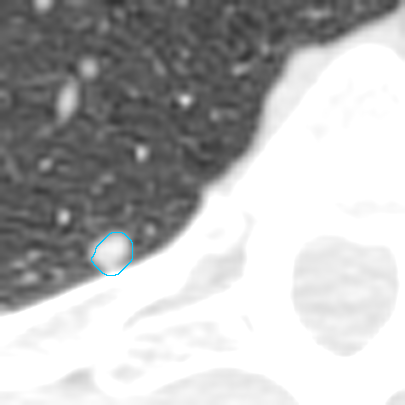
Chest CT, transverse slice, magnified, lung window (level -600, width 1500 HU).
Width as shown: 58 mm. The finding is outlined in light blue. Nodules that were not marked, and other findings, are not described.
On this image: A solid nodule is seen in the lung; it measures about 6 mm on this slice.